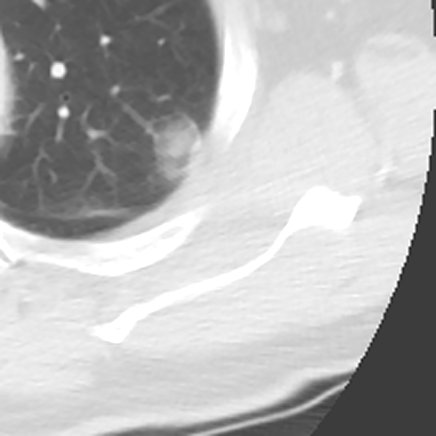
CT of the lungs, seven enlarged axial slices from top to bottom, lung window settings.
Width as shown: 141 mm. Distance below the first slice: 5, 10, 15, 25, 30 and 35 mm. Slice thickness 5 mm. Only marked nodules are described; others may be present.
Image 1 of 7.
A solid mass is seen in the lung; it measures about 24 by 15 mm on this slice.
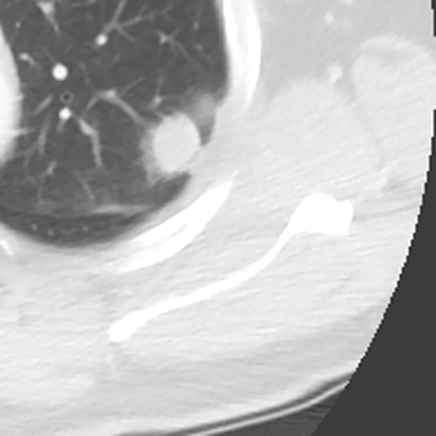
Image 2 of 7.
Solid mass in the lung, about 36 by 20 mm.
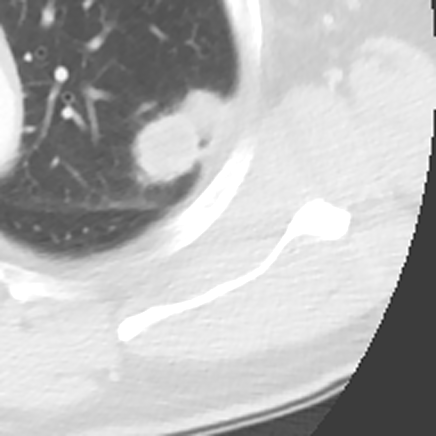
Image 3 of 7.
A solid mass is seen in the lung; it measures about 40 by 22 mm on this slice.
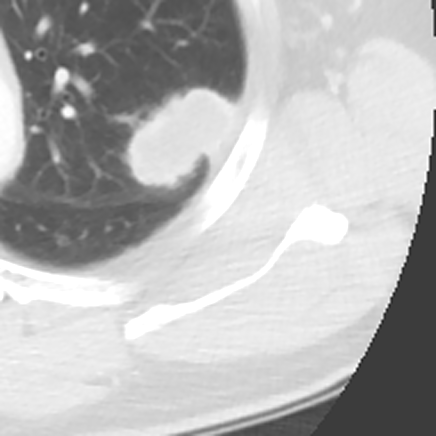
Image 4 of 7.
There is a solid mass in the lung, in contact with the chest wall pleura, measuring about 44 by 27 mm.
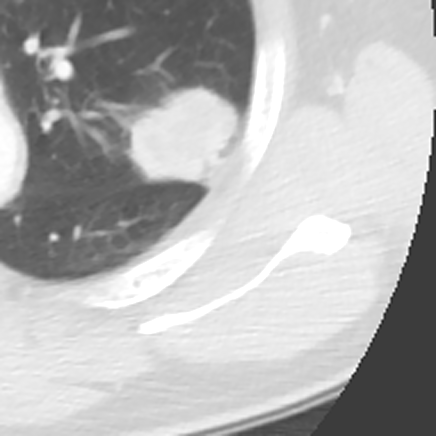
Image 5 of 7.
A solid mass is seen in the lung, in contact with the chest wall pleura; it measures about 38 by 32 mm on this slice. It is dense throughout, with no ground-glass part.
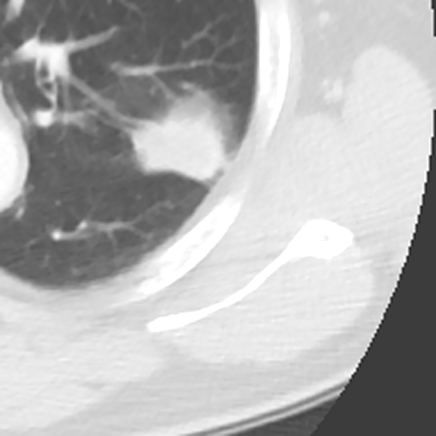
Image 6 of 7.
Solid mass in the lung, abutting the pleura, about 36 by 29 mm.
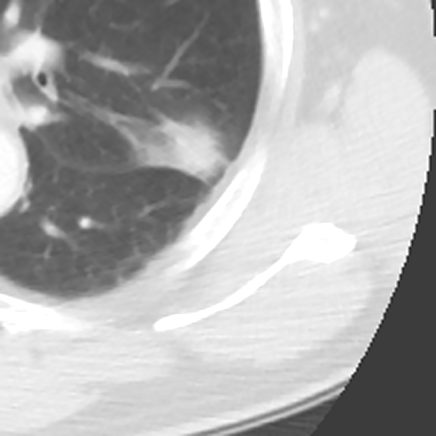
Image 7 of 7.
A solid mass is seen in the lung; it measures about 29 by 20 mm on this slice.
Conclusion: Solid mass in the lung, up to 44 mm on these images.